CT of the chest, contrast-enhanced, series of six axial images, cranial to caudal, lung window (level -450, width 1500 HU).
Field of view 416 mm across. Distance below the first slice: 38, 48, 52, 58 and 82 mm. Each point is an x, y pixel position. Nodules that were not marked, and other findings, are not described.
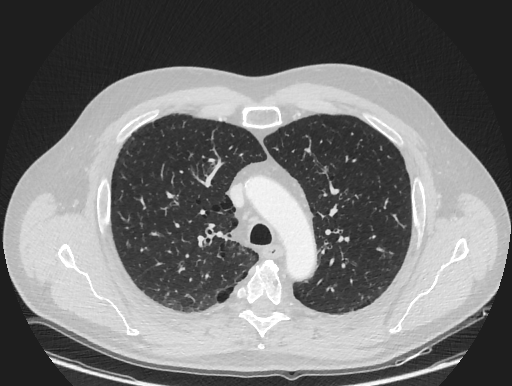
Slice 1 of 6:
No marked nodule on this slice.
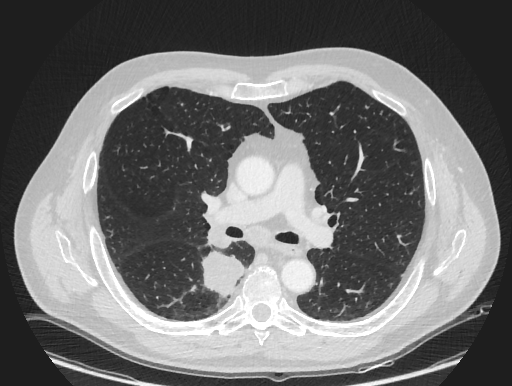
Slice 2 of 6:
There is a solid lung mass in the right mid lung, posterior, abutting the mediastinal or hilar structures, measuring about 3.9 x 3.5 cm. It is of uniform soft-tissue density and hides the vessels within it. Position: (221, 272).
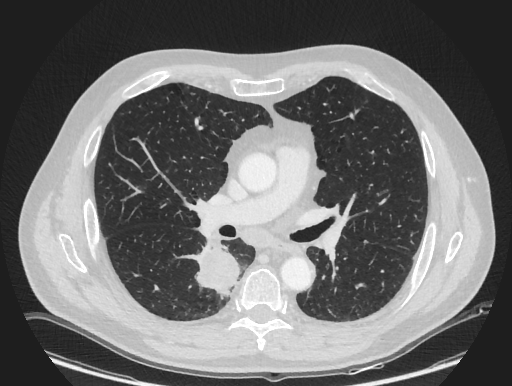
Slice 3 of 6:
It measures about 4.7 x 3.7 cm on this slice. It is largest on this slice. It lies at (219, 270).
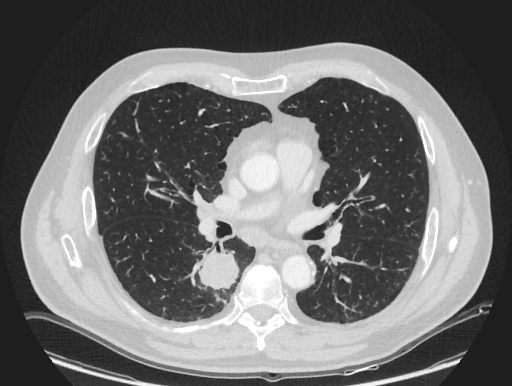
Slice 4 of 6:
It measures about 3.7 x 3.3 cm on this slice. Location on the image: (219, 271).
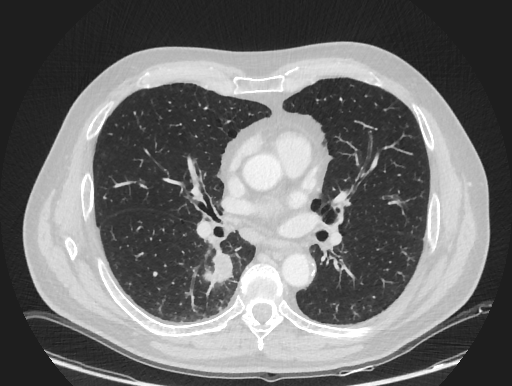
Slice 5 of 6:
It measures about 2.8 x 2.4 cm on this slice. It is larger on the slices above. Location on the image: (223, 270).
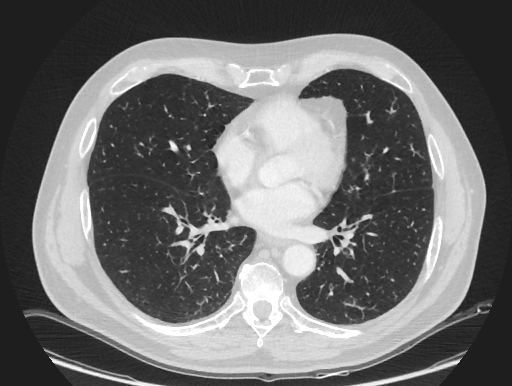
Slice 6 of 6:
No nodule is recorded at this level.
Summary: Solid lung mass in the right mid zone. It is 4.7 x 3.7 cm at its widest and spans 36 mm craniocaudally.